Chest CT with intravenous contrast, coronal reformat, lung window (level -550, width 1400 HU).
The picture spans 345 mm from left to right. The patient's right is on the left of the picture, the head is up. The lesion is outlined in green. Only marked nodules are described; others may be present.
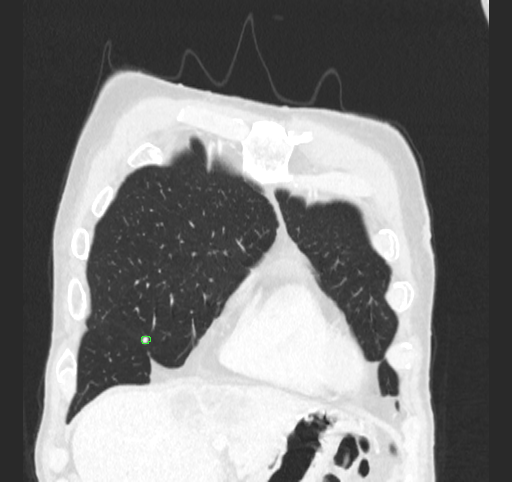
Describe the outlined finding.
There is a lung nodule in the right lower lung, measuring about 5 mm.